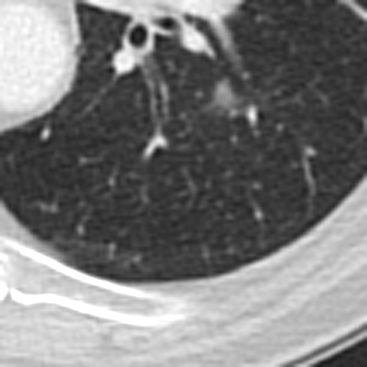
Chest CT, six enlarged axial slices from top to bottom, lung window.
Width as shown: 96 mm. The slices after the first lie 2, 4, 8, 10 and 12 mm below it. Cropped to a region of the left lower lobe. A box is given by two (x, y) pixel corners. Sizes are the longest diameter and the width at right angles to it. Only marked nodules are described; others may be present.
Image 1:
This slice shows a solid pulmonary nodule of about 8 by 6 mm in the left lower lobe. It is larger on the slices below. It lies within (216, 79)-(239, 109).
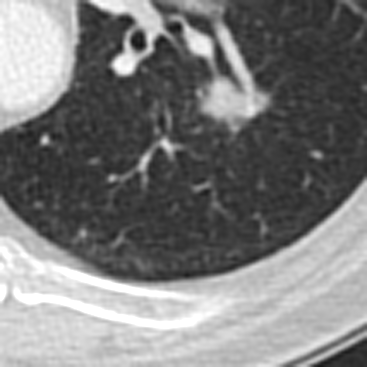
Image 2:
This slice shows a solid pulmonary nodule of about 13 by 12 mm in the left lower lobe. This slice passes near its upper edge. Position: (200, 79)-(249, 122).
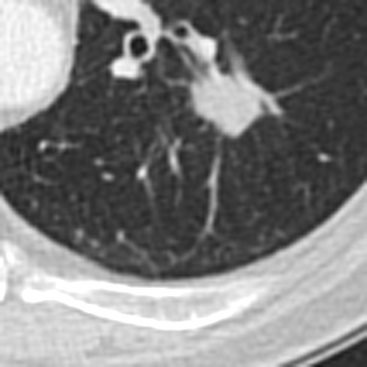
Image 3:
This slice shows a solid pulmonary nodule of about 21 by 18 mm in the left lower lobe, surrounded by aerated lung. It is of uniform soft-tissue density and hides the vessels within it. Location on the image: (192, 65)-(260, 143).
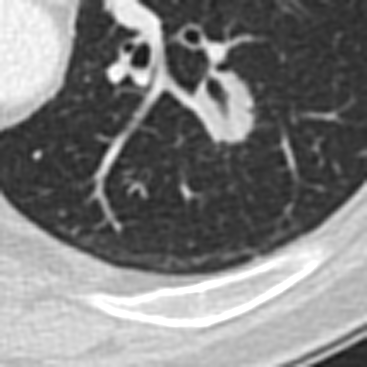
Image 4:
A solid pulmonary nodule is seen in the left lower lobe, away from the chest wall; it measures about 20 by 16 mm on this slice. It lies within (196, 72)-(256, 143).
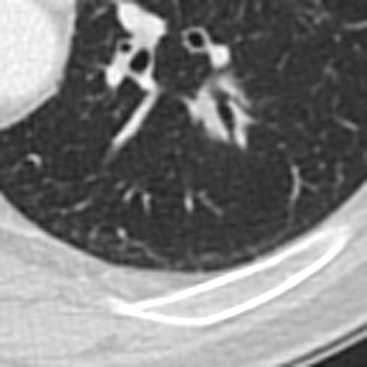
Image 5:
There is a solid pulmonary nodule in the left lower lobe, away from the chest wall, measuring about 20 by 15 mm. Location on the image: (192, 75)-(253, 146).
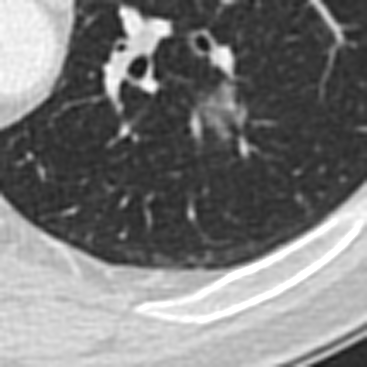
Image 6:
A solid pulmonary nodule is seen in the left lower lobe; it measures about 14 by 12 mm on this slice. This slice passes near its lower edge. Location on the image: (202, 82)-(246, 136).
Impression: Solid pulmonary nodule in the left lower lobe, up to 21 mm on these images.